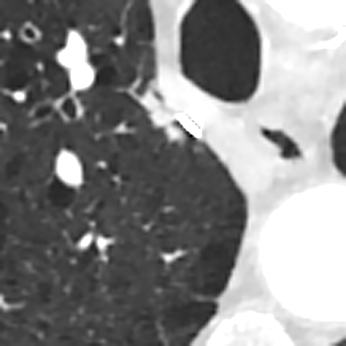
Thoracic CT, transverse slice, magnified, lung window (level -550, width 1400 HU).
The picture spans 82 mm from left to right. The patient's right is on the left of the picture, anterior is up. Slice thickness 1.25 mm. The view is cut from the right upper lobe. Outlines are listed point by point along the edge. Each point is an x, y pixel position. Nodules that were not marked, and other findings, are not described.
Findings: This slice shows a solid lung nodule of about 14 x 5 mm in the right upper lobe. It is larger on the slices above. Its edge follows 148,92 143,102 152,112 153,122 169,138 183,141 186,135.